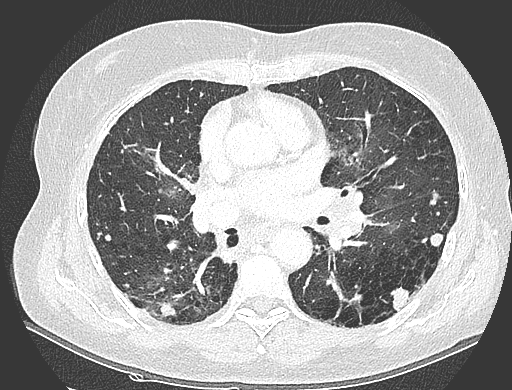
CT of the chest, contrast-enhanced, six axial slices from top to bottom, lung window (level -600, width 1500 HU).
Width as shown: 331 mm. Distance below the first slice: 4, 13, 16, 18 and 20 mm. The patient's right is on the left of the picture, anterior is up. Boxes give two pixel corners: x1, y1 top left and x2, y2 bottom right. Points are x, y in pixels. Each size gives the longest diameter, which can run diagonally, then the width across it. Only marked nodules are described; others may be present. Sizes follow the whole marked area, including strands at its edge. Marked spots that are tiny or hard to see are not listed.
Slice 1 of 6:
This slice shows eight pulmonary nodules. (1) Nodule, 5 mm, in the right lung, within x1=104 y1=234 x2=111 y2=240. (2) Nodule, 3 mm, in the right mid zone, posterior, at (127, 286). (3) Nodule, 3 mm, in the right lung, at (160, 190). (4) 11 x 9 mm nodule in the right lung, posteriorly, within x1=160 y1=303 x2=175 y2=315. (5) Nodule, 6 mm, in the left mid lung, posteriorly, within x1=354 y1=293 x2=361 y2=302. (6) 16 x 11 mm nodule in the left mid lung, posteriorly, in contact with the chest wall pleura, within x1=393 y1=288 x2=408 y2=311. (7) 9 x 5 mm nodule in the left mid lung, within x1=430 y1=192 x2=438 y2=205. (8) Nodule, 10 x 8 mm, in the left mid lung, in contact with the chest wall pleura, within x1=431 y1=233 x2=443 y2=246.
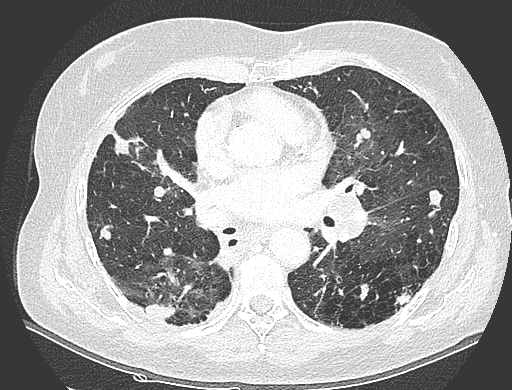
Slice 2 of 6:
This slice shows at least eight lesions. (1) Nodule, 9 x 6 mm, in the right lung, subpleural, within x1=100 y1=229 x2=111 y2=240. (2) Solid nodule, 18 x 11 mm, in the right lung, anterior, within x1=113 y1=130 x2=128 y2=155. (3) Irregular mass or group of merging nodules, 32 x 13 mm, in the right lung, posterior, against the costal pleura, within x1=127 y1=301 x2=175 y2=324. (4) Nodule, 8 mm, in the right lung, surrounded by aerated lung, within x1=154 y1=187 x2=165 y2=197. (5) 14 x 8 mm cluster of touching nodules or irregular nodule in the left mid lung, anterior, away from the chest wall, within x1=355 y1=128 x2=370 y2=146. (6) Nodule, 12 x 6 mm, in the left mid lung, posterior, surrounded by aerated lung, within x1=360 y1=283 x2=368 y2=301. (7) Nodule, 11 x 8 mm, in the left mid lung, posterior, within x1=396 y1=293 x2=411 y2=305. (8) Nodule, 12 x 10 mm, in the left mid zone, close to the pleura, within x1=428 y1=189 x2=443 y2=206.
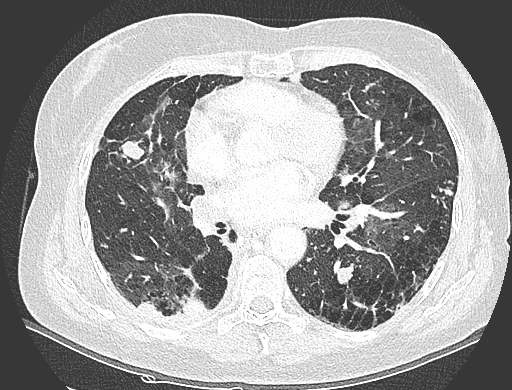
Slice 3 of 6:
There are five pulmonary nodules on this slice. (1) 15 x 10 mm solid nodule in the right lung, anteriorly, within x1=123 y1=142 x2=144 y2=159. (2) Nodule, 8 x 6 mm, in the right lung, within x1=165 y1=171 x2=176 y2=181. (3) 8 x 6 mm nodule in the left lung, anteriorly, within x1=290 y1=73 x2=301 y2=83. (4) 15 x 11 mm nodule in the left lung, posteriorly, surrounded by aerated lung, within x1=337 y1=264 x2=353 y2=283. (5) 6 x 4 mm nodule in the left lung, within x1=446 y1=189 x2=453 y2=195.
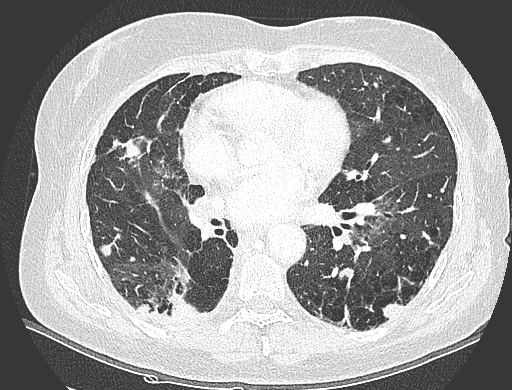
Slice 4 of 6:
There are four pulmonary nodules on this slice. (1) 8 mm nodule in the right lower zone, posteriorly, within x1=102 y1=246 x2=111 y2=256. (2) 12 x 11 mm solid nodule in the right lung, anteriorly, within x1=126 y1=139 x2=140 y2=157. (3) 11 x 8 mm nodule in the left lung, posteriorly, within x1=339 y1=267 x2=354 y2=279. (4) 14 x 8 mm nodule in the left lung, posterior, abutting the pleura, within x1=383 y1=305 x2=404 y2=318.
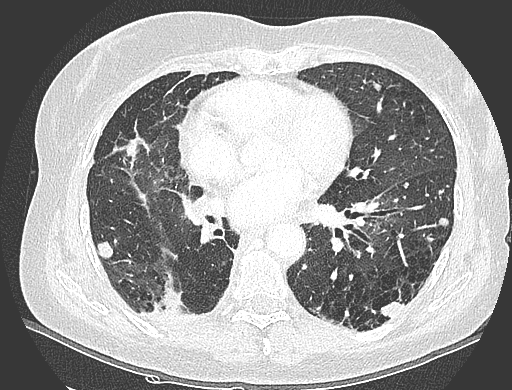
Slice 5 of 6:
This slice shows at least four nodules. (1) Nodule, 12 x 10 mm, in the lower zone of the right lung, posterior, against the costal pleura, within x1=98 y1=241 x2=113 y2=259. (2) 13 x 9 mm solid nodule in the right lung, anteriorly, within x1=126 y1=138 x2=137 y2=157. (3) 17 x 9 mm nodule in the left lung, posterior, in contact with the chest wall pleura, within x1=381 y1=302 x2=404 y2=317. (4) 7 x 5 mm nodule in the left lung, close to the pleura, within x1=439 y1=219 x2=449 y2=226.
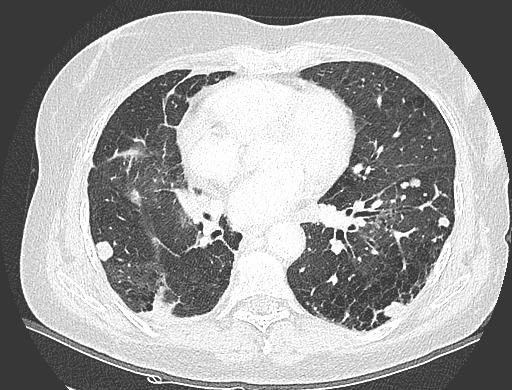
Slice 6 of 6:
This slice shows at least four nodules. (1) Nodule, 14 x 13 mm, in the right lower lung, posterior, against the costal pleura, within x1=96 y1=241 x2=114 y2=261. (2) 15 x 8 mm nodule in the left lung, posteriorly, against the costal pleura, within x1=384 y1=302 x2=404 y2=316. (3) Cluster of touching nodules or irregular nodule, 13 x 7 mm, in the left lung, within x1=401 y1=177 x2=420 y2=188. (4) Nodule, 7 mm, in the left lung, subpleural, within x1=439 y1=218 x2=449 y2=226.
Summary: These slices show multiple lesions in both lungs.